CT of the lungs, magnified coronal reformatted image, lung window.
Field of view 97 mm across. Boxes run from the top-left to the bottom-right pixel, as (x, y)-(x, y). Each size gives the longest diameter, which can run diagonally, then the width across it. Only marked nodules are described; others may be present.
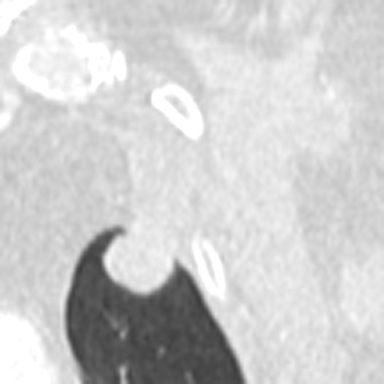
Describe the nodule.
A solid nodule is seen in the lung; it measures about 19 by 15 mm on this plane.
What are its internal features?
It is of uniform soft-tissue density and hides the vessels within it.
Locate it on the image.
Location on the image: (109, 234)-(180, 290).